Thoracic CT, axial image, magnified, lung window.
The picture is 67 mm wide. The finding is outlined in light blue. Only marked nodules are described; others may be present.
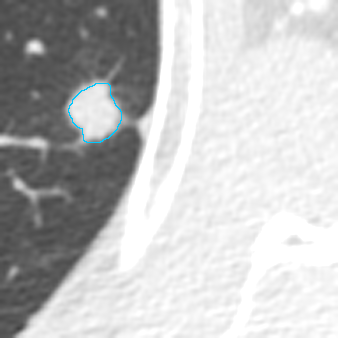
{"findings": "A solid nodule is seen in the lung; it measures about 12 by 10 mm on this slice.", "appearance": "It is dense throughout, with no ground-glass part."}